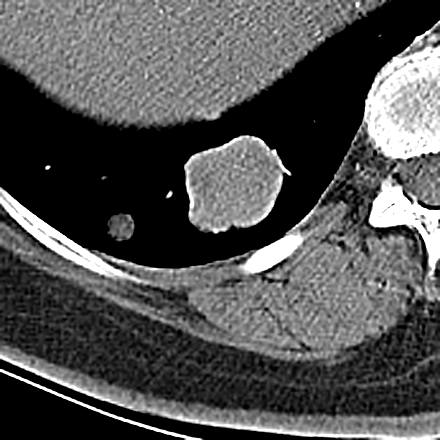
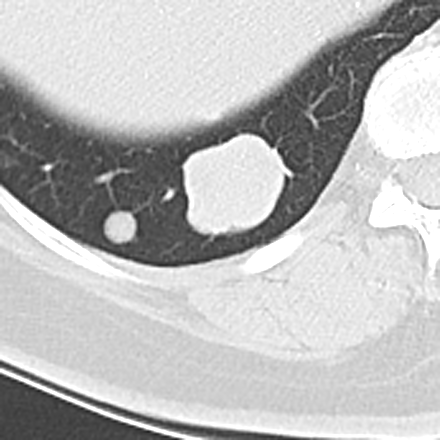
Thoracic CT, axial slice, magnified, mediastinal window, then lung window.
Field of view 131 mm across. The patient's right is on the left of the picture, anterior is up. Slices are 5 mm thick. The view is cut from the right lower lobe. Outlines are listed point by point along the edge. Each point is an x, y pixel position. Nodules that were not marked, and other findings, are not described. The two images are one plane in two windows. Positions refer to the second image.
Two lesions are seen on this slice. (1) 1.2 x 1.1 cm nodule in the right lung, peripheral, outline 106,211 104,231 109,240 128,243 136,232 134,215 130,211. (2) Solid mass, 3.4 x 3.0 cm, in the right lower lobe, subpleural, outline 265,140 244,137 188,159 186,220 194,230 235,236 247,233 264,222 284,188 284,161.